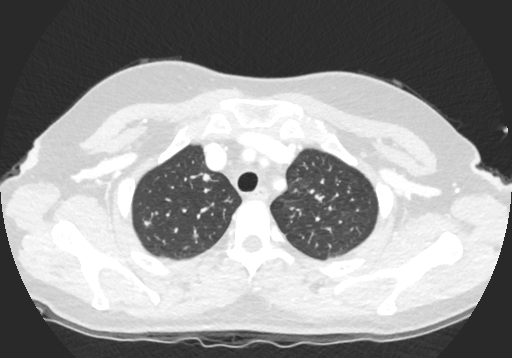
Thoracic CT with intravenous contrast, axial image, lung window (level -550, width 1400 HU).
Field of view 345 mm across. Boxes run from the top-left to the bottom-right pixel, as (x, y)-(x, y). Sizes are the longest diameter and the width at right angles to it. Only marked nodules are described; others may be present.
Two nodules are seen on this slice. (1) Nodule, 5 mm, in the right apical zone, close to the pleura, within (144, 221)-(150, 226). (2) 6 mm nodule in the right apical zone, anteriorly, within (202, 173)-(211, 182).